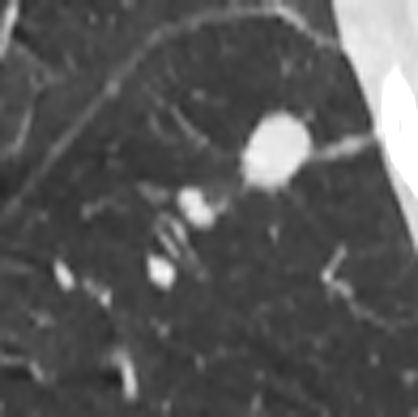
CT of the lungs, targeted coronal reformat, lung window settings.
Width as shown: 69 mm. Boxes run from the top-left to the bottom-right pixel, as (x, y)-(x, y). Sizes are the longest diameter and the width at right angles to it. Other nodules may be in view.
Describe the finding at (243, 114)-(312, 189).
Solid nodule, about 14 x 11 mm. It is dense throughout, with no ground-glass part.